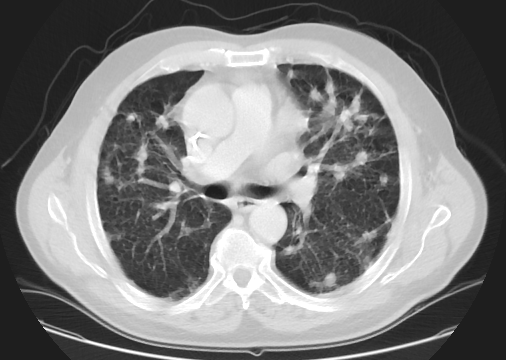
CT of the chest with intravenous contrast, an overview slice, then enlarged views.
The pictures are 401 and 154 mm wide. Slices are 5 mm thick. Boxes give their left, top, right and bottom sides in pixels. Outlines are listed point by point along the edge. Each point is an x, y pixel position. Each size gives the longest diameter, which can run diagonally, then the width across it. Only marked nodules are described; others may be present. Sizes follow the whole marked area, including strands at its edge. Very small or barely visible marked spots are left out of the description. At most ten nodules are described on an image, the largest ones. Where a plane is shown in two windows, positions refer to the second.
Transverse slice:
This slice shows at least 12 lesions. (1) Lesion, 14 by 9 mm, in the right lung, within left=105, top=168, right=116, bottom=184. (2) Lesion, 24 by 9 mm, in the right lung, within left=136, top=144, right=147, bottom=174. (3) Nodule, 13 by 13 mm, in the right lung, anteriorly, within left=155, top=115, right=170, bottom=129. (4) Cluster of touching nodules or irregular nodule, 24 by 11 mm, in the mid zone of the left lung, posteriorly, within left=309, top=272, right=337, bottom=287. (5) Irregular mass or group of merging nodules, 32 by 28 mm, in the left lung, anteriorly, close to the pleura, within left=309, top=80, right=338, bottom=118. (6) 12 by 11 mm solid nodule in the left lung, anterior, close to the pleura, within left=335, top=166, right=345, bottom=180. (7) 32 by 30 mm irregular mass or group of merging nodules in the left lung, anteriorly, peripheral, outline (360, 94) (357, 95) (349, 106) (341, 112) (343, 123) (349, 132) (351, 132) (355, 122) (364, 125) (369, 116) (373, 119) (378, 119) (377, 114) (361, 114) (359, 112) (361, 107). (8) Solid nodule, 11 by 9 mm, in the left lung, anterior, close to the pleura, within left=354, top=151, right=366, bottom=163. (9) Nodule, 20 by 10 mm, in the left lung, posteriorly, peripheral, within left=361, top=223, right=380, bottom=241. (10) 10 by 6 mm nodule in the left lung, peripheral, within left=380, top=174, right=387, bottom=186.
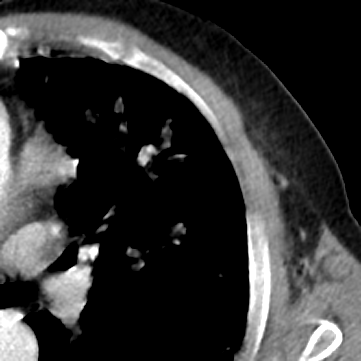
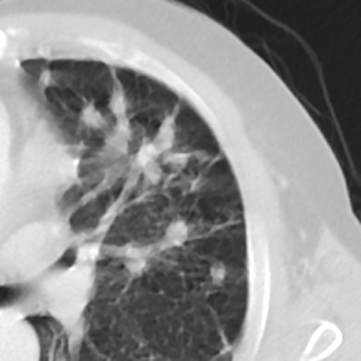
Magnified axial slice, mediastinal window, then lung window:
This slice shows at least seven lesions. (1) Nodule, 7 mm, within left=43, top=69, right=54, bottom=84. (2) Solid nodule, 13 by 9 mm, subpleural, within left=80, top=104, right=106, bottom=129. (3) 32 by 16 mm group of merging nodules or irregular mass, close to the pleura, within left=100, top=89, right=133, bottom=160. (4) Solid nodule, 12 by 10 mm, close to the pleura, within left=128, top=248, right=147, bottom=275. (5) Irregular mass or group of merging nodules, 32 by 30 mm, subpleural, outline (174, 115) (139, 148) (141, 164) (154, 186) (165, 168) (182, 173) (192, 156) (199, 162) (208, 161) (206, 152) (177, 152) (173, 148) (177, 139). (6) Solid nodule, 11 by 9 mm, subpleural, within left=164, top=220, right=186, bottom=243. (7) 10 by 6 mm nodule, subpleural, within left=212, top=263, right=225, bottom=285.
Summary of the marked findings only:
Multiple pulmonary lesions in both lungs.